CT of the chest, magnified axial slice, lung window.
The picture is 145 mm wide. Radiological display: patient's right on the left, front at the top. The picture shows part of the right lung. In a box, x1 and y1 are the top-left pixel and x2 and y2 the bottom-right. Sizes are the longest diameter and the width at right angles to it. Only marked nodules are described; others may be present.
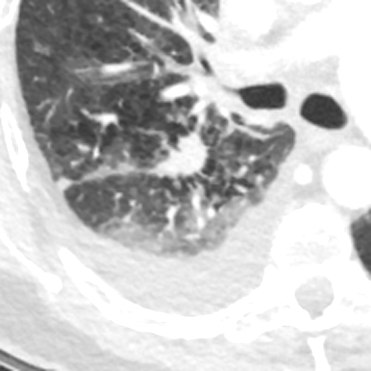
A solid lesion is seen in the right lung; it measures about 2.4 x 1.6 cm on this slice. Its bounding box is x1=152 y1=133 x2=207 y2=178.